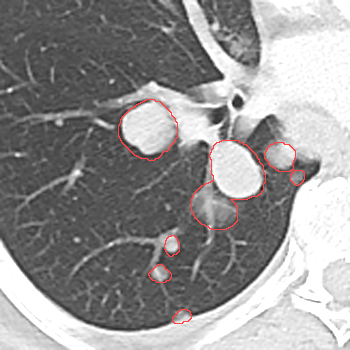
Chest CT, targeted axial image, lung window settings.
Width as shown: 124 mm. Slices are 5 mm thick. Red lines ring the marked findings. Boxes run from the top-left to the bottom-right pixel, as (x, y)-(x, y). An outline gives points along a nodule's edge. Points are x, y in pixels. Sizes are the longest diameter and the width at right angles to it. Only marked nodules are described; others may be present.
On this image: Seven lesions are seen on this slice. (1) 20 x 20 mm solid nodule, outline (147, 101) (123, 118) (120, 135) (135, 153) (153, 158) (161, 150) (166, 149) (173, 140) (175, 123) (159, 103). (2) Nodule, 7 x 5 mm, surrounded by aerated lung, outline (150, 274) (157, 280) (164, 280) (169, 276) (161, 266). (3) Nodule, 6 x 4 mm, surrounded by aerated lung, within (166, 237)-(177, 254). (4) 6 x 3 mm nodule, within (174, 311)-(189, 321). (5) Solid mass, 32 x 22 mm, outline (237, 142) (215, 146) (211, 155) (215, 180) (202, 187) (193, 199) (196, 216) (212, 227) (225, 227) (235, 220) (235, 207) (229, 197) (246, 197) (261, 189) (261, 166) (254, 155). (6) Nodule, 11 x 9 mm, outline (271, 146) (266, 154) (271, 164) (279, 169) (291, 168) (293, 151) (282, 144). (7) Nodule, 4 mm, within (292, 172)-(302, 183).
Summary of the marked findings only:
Seven pulmonary lesions, the largest 32 mm on this slice.